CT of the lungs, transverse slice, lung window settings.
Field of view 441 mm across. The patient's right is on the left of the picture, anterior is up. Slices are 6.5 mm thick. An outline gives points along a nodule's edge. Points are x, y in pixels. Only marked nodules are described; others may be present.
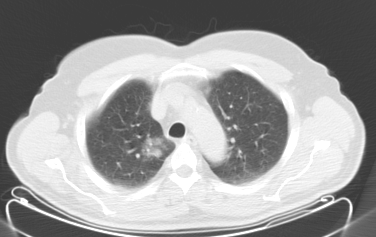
Description: This slice shows a solid mass of about 3.0 x 2.7 cm in the right upper zone. Its outline runs through 162,137 155,136 148,138 143,143 142,152 149,158 151,157 159,158 162,154 161,150 162,149 164,150 167,149 167,147 163,143 163,138.